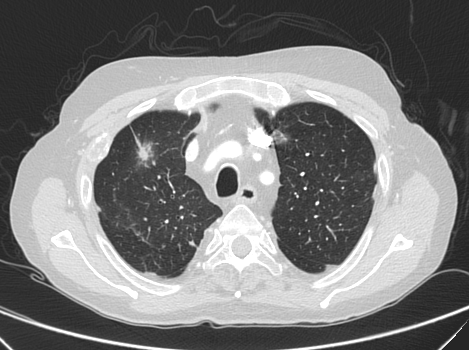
Thoracic CT, transverse slice, lung window settings.
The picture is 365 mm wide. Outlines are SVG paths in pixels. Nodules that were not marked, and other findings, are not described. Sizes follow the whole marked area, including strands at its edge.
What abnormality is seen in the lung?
There is a solid nodule in the right upper zone, anteriorly, measuring about 20 x 11 mm. It is larger on the slices above.
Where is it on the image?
Its edge follows M136 137L137 143L141 148V150L138 153L143 160H147L150 146L148 145L142 148Z.